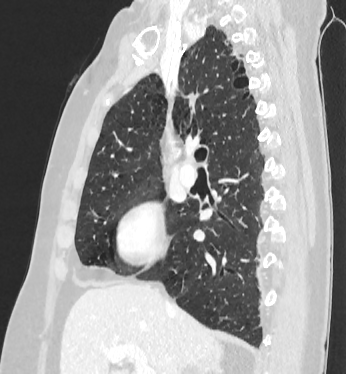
CT of the chest, sagittal reformatted image, lung window (level -500, width 1500 HU).
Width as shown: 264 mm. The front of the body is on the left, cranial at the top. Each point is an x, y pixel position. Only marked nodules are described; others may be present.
FINDINGS: There is a solid nodule in the upper lobe, measuring about 1.0 x 0.8 cm. It is dense throughout, with no ground-glass part. It lies at (192, 97).